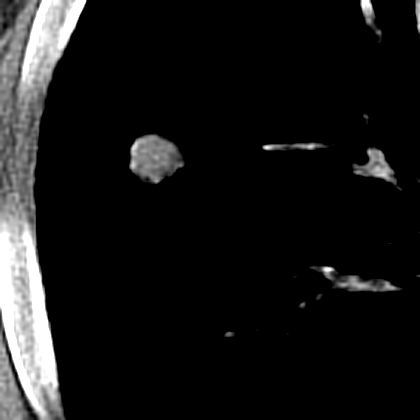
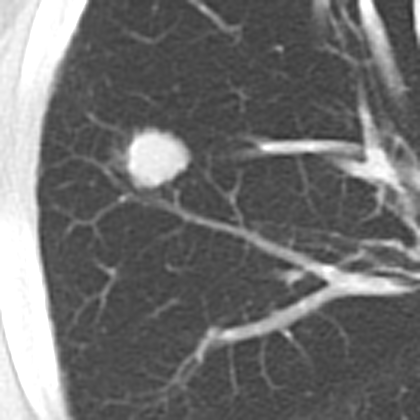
Chest CT, enlarged axial image, mediastinal window, then lung window.
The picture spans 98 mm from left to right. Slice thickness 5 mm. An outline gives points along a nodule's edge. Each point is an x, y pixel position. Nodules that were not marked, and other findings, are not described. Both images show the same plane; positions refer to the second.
FINDINGS: This slice shows a solid nodule of about 17 by 15 mm in the lung, away from the chest wall. Its edge follows 131,138 124,165 131,188 159,189 188,173 192,148 184,137 166,131 138,131.
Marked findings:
Solid nodule in the lung, 17 mm.